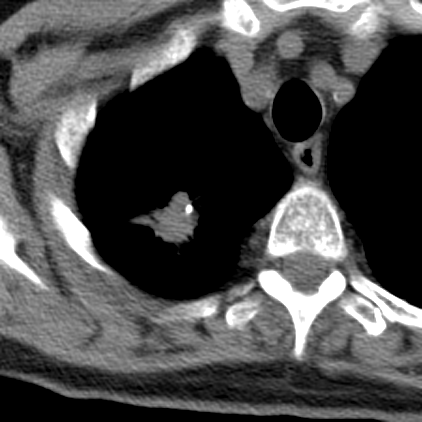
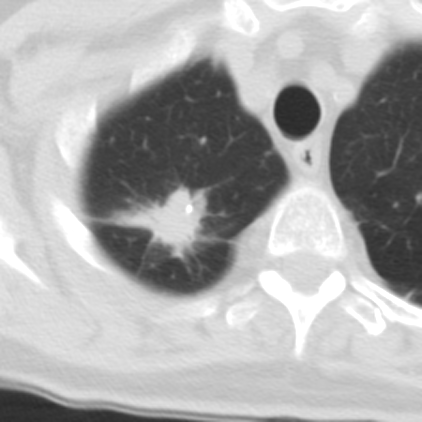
CT of the lungs, targeted axial image, shown in a soft-tissue window and a lung window.
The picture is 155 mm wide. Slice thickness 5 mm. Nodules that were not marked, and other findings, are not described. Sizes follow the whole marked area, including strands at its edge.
Description: This slice shows an irregular solid mass of about 36 by 26 mm in the lung, peripheral. Calcification is seen within it. It lies about 8 mm from the chest wall pleura.
Impression: 36 mm solid mass in the lung.